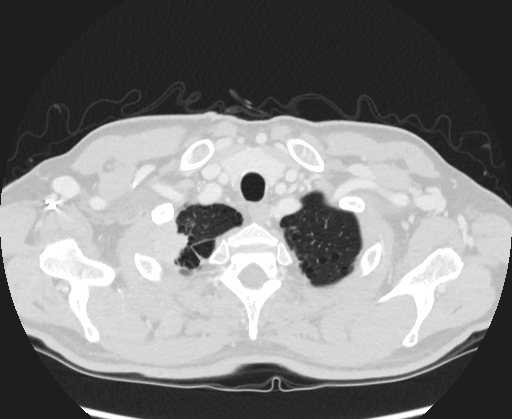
CT of the chest, axial slice, lung window (level -450, width 1500 HU).
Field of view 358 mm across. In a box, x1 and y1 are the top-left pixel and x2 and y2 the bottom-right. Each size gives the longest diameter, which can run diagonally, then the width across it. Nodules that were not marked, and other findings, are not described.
On this image: This slice shows a mass of about 30 x 21 mm in the right upper lobe. It is larger on the slices below. Its bounding box is x1=156 y1=221 x2=185 y2=262.